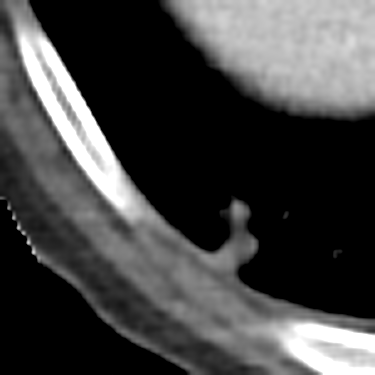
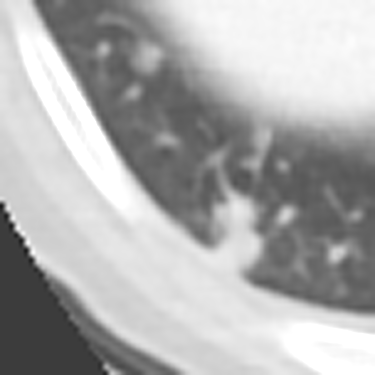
CT of the lungs, enlarged transverse slice, mediastinal window, then lung window.
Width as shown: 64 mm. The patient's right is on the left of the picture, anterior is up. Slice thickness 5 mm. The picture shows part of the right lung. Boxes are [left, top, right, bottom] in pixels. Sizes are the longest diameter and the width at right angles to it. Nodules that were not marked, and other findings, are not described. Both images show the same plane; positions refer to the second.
Description: There are two pulmonary nodules on this slice. (1) 6 mm nodule in the right lung, within [133, 44, 162, 78]. (2) 14 by 8 mm solid nodule in the right lung, abutting the pleura, within [217, 192, 265, 275].
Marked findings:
Multiple pulmonary nodules, up to 14 mm here.